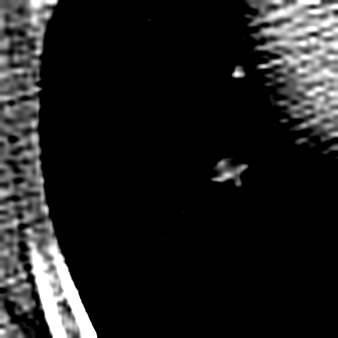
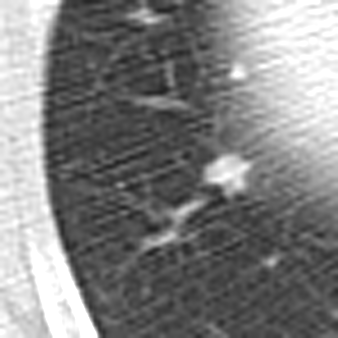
CT of the chest, magnified axial image, shown in a soft-tissue window and a lung window.
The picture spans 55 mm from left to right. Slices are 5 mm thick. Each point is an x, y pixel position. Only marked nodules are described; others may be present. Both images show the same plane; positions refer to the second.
FINDINGS: A nodule is seen in the lung; it measures about 9 x 7 mm on this slice. Location on the image: (231, 176).
Impression: Nodule in the lung, mean diameter 8 mm.